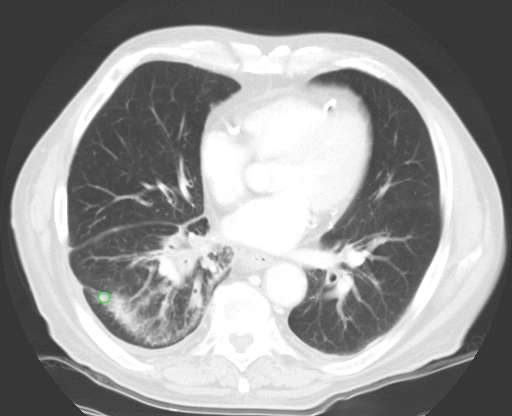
CT of the lungs, transverse slice, lung window (level -600, width 1500 HU).
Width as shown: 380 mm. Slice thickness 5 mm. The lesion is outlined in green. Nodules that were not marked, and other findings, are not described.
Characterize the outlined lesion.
This slice shows a rounded solid nodule of about 7 mm in the right lower lobe, posterior, close to the pleura.